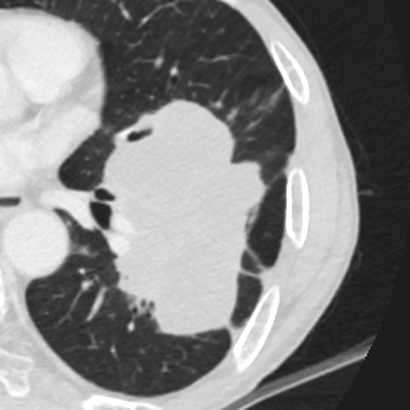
CT of the chest, enlarged axial slice, lung window settings.
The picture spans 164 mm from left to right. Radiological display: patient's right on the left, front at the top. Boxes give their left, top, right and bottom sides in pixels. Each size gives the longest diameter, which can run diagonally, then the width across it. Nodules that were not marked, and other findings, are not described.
A solid mass is seen in the lung; it measures about 9.4 x 6.5 cm on this slice. It is of uniform soft-tissue density and hides the vessels within it. Location on the image: left=102, top=97, right=266, bottom=333.